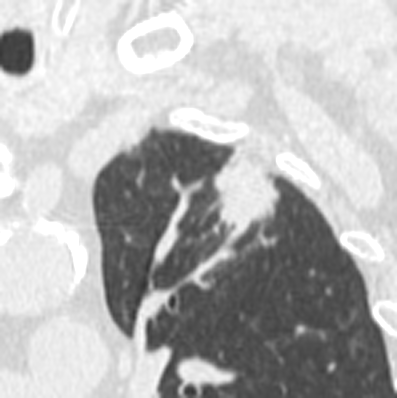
Thoracic CT, targeted coronal reconstruction, lung window.
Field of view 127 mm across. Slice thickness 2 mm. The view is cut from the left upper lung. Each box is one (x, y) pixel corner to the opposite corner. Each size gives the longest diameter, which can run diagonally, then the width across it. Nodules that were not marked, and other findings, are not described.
Solid lung mass in the left upper lung, about 24 by 21 mm. It is dense throughout, with no ground-glass part. Its bounding box is (214, 154) to (281, 228).